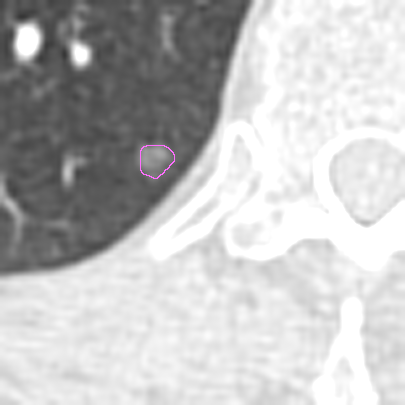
CT of the chest, targeted transverse slice, lung window settings.
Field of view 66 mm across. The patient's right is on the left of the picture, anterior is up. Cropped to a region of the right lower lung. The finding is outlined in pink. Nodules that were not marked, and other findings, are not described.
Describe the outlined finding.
A lung nodule is seen in the lower zone of the right lung; it measures about 6 mm on this slice.